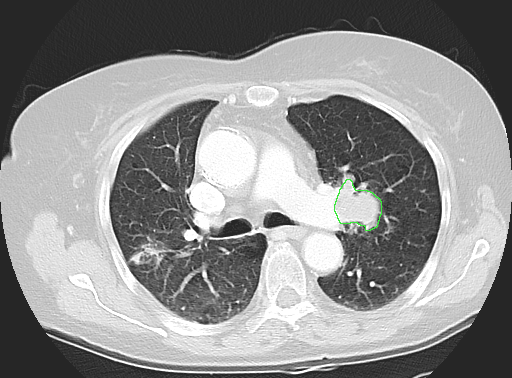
Thoracic CT, axial slice, lung window settings.
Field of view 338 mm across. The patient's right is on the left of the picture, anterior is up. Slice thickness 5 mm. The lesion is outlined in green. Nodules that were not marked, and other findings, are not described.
Description: Solid mass in the left lung, about 36 by 30 mm. It is of uniform soft-tissue density and hides the vessels within it.
Conclusion: Solid mass in the left lung, 36 mm.